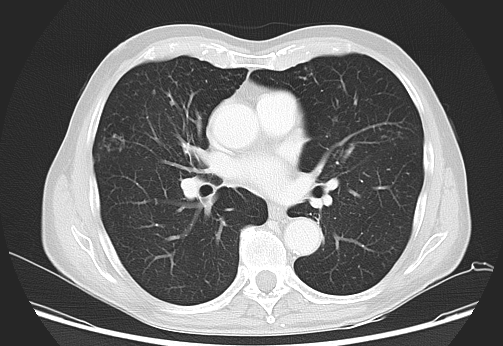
CT of the lungs, contrast-enhanced, transverse slice at the level of the middle lung zones, lung window.
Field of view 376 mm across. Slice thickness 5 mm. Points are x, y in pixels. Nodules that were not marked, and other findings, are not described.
There are two pulmonary nodules on this slice. (1) 0.5 x 0.4 cm nodule in the right mid lung, anterior, surrounded by aerated lung, at (153, 92). (2) 0.5 x 0.4 cm nodule in the right mid zone, anteriorly, surrounded by aerated lung, at (172, 103).